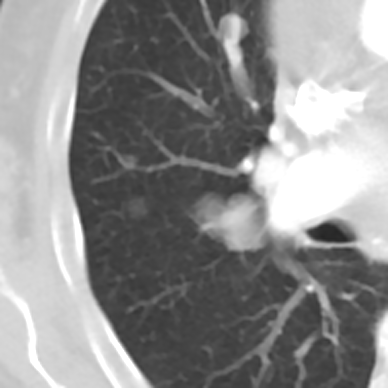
CT of the chest, five enlarged axial slices from top to bottom, lung window.
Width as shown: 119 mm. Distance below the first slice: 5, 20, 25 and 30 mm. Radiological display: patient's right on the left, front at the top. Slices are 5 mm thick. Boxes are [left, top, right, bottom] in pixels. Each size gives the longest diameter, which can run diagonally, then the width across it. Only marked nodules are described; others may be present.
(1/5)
There are two pulmonary nodules on this slice. (1) Solid nodule, 2.4 x 1.8 cm, abutting the mediastinal or hilar structures, within [193, 195, 264, 252]. (2) Nodule, 0.9 x 0.8 cm, within [220, 12, 245, 42].
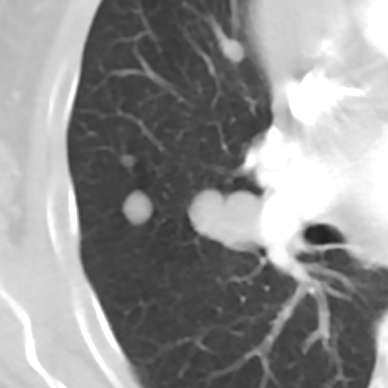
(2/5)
This slice shows four pulmonary nodules. (1) 0.4 x 0.4 cm nodule, surrounded by aerated lung, within [123, 152, 134, 165]. (2) 1.1 x 0.9 cm nodule, surrounded by aerated lung, within [123, 190, 149, 225]. (3) 2.6 x 2.0 cm solid nodule, abutting the mediastinal or hilar structures, within [189, 189, 260, 249]. (4) Nodule, 0.7 x 0.5 cm, within [226, 41, 243, 62].
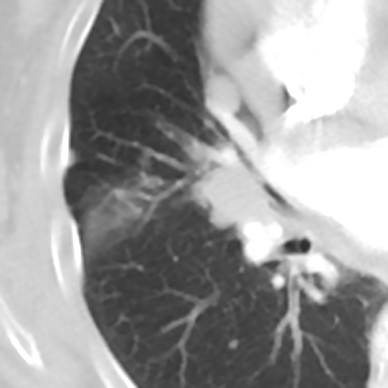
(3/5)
This slice shows two pulmonary lesions. (1) 1.4 x 0.8 cm nodule, within [205, 74, 239, 114]. (2) Solid mass, 3.4 x 2.1 cm, against the mediastinum or hilum, within [197, 166, 301, 237].
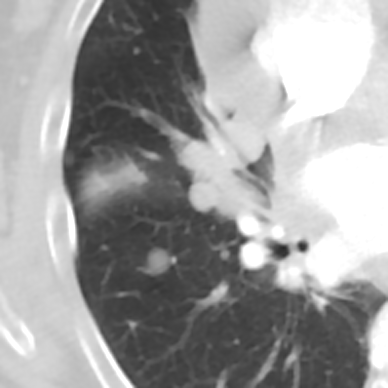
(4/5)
This slice shows three pulmonary nodules. (1) 0.8 x 0.7 cm nodule, within [150, 248, 169, 274]. (2) Solid nodule, 0.9 x 0.8 cm, within [191, 185, 217, 210]. (3) 0.4 x 0.3 cm nodule, within [220, 249, 229, 259].
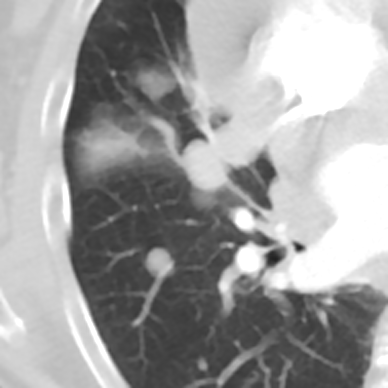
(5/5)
This slice shows two pulmonary nodules. (1) Nodule, 1.1 x 0.7 cm, away from the chest wall, within [150, 246, 173, 278]. (2) 3.0 x 1.9 cm solid nodule, against the mediastinum or hilum, within [187, 120, 254, 210].
Conclusion: These slices show multiple lesions.